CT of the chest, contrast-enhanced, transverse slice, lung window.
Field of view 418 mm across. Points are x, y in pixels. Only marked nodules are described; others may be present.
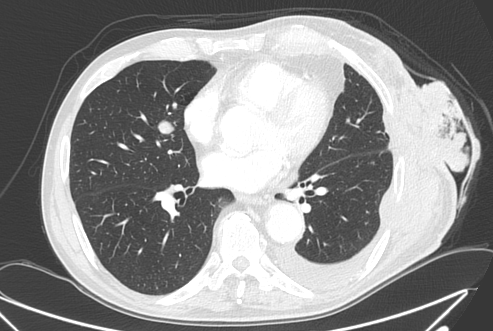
This slice shows a solid lung nodule of about 14 x 11 mm in the right mid zone. It lies at (165, 127).